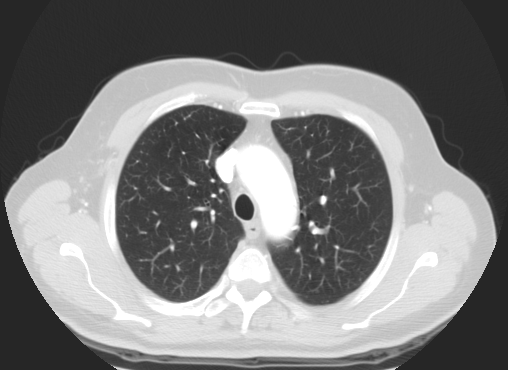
CT of the lungs, four axial slices from top to bottom, lung window (level -500, width 1500 HU).
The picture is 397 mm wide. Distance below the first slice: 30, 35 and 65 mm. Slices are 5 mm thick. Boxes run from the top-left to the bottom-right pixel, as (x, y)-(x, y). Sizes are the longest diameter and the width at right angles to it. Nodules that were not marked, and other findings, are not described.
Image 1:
No marked nodule on this slice.
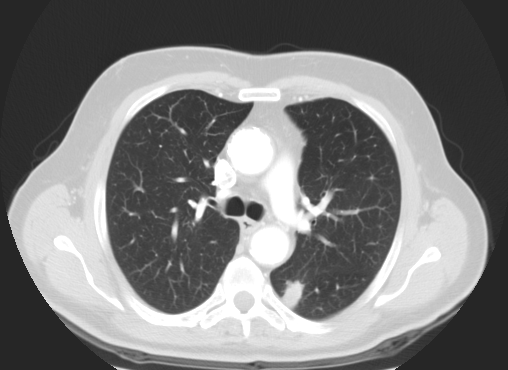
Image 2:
There is a solid nodule in the left lung, posterior, measuring about 22 by 16 mm. It is of uniform soft-tissue density and hides the vessels within it. It lies within (282, 281)-(304, 308).
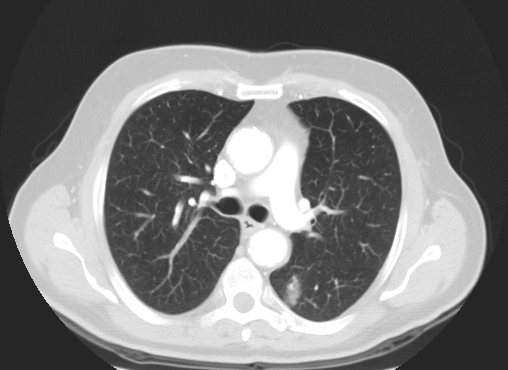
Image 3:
About 23 by 12 mm here. Location on the image: (287, 277)-(302, 306).
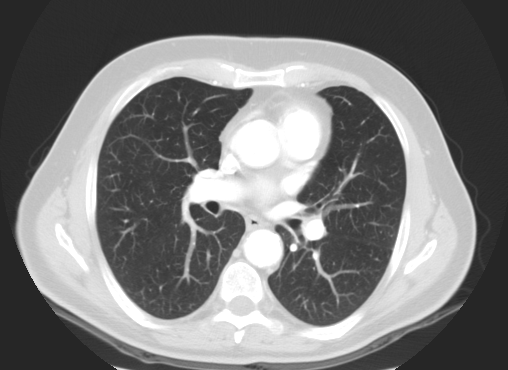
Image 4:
No marked nodule on this slice.
Impression: Solid nodule in the left lung, up to 23 mm on these images.